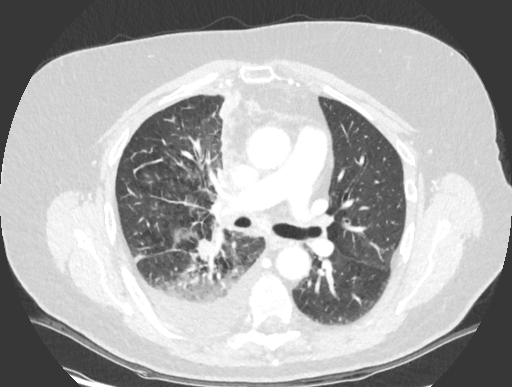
CT of the lungs, transverse slice, lung window settings.
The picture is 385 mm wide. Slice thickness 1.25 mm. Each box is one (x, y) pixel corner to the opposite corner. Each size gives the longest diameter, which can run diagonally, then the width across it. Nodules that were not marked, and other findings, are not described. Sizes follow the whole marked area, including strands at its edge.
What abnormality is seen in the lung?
There is a solid lesion in the right lung, posterior, measuring about 30 by 20 mm.
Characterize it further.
It is dense throughout, with no ground-glass part.
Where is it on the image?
Position: (197, 226) to (224, 265).